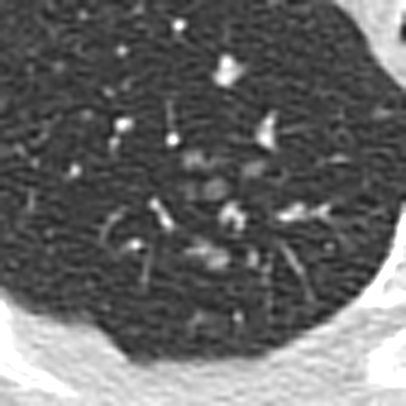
CT of the lungs, enlarged axial image, lung window settings.
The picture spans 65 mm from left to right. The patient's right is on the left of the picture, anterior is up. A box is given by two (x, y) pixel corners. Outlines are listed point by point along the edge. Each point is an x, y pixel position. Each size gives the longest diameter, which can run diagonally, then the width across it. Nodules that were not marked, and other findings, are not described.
This slice shows three pulmonary nodules. (1) 0.8 x 0.5 cm nodule, peripheral, outline (198, 239) (188, 255) (211, 275) (227, 275) (232, 254) (211, 239). (2) 0.5 x 0.4 cm subsolid lesion, within (201, 182)-(233, 204). (3) 0.5 x 0.3 cm subsolid lesion, within (239, 167)-(266, 181).